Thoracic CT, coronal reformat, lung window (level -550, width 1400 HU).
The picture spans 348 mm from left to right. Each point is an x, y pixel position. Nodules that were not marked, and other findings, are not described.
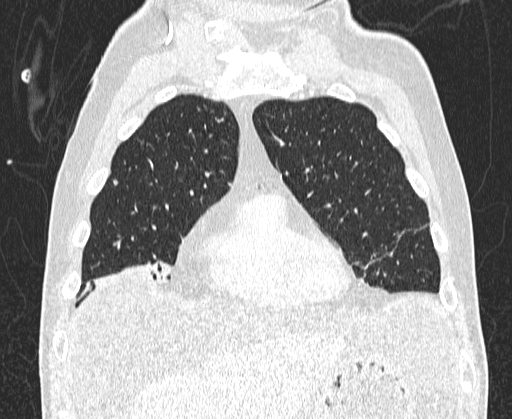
Findings: This plane shows a nodule of about 0.5 x 0.4 cm in the mid zone of the right lung. It lies at (116, 182).
Impression: Nodule in the right mid lung, mean diameter 0.5 cm.